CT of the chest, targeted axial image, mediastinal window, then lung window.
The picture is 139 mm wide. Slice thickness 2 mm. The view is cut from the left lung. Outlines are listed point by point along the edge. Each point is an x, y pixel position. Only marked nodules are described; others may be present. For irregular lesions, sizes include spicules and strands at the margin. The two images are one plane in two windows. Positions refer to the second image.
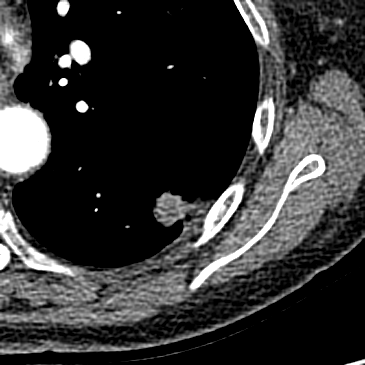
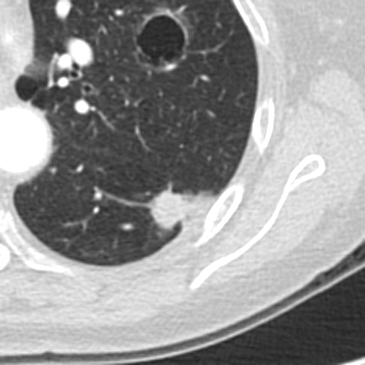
Solid nodule in the left lung, against the costal pleura, about 2.5 x 2.0 cm. Outline: 170,183 159,199 149,202 151,214 162,228 170,229 179,221 183,229 189,231 205,211 213,196 177,194 170,189.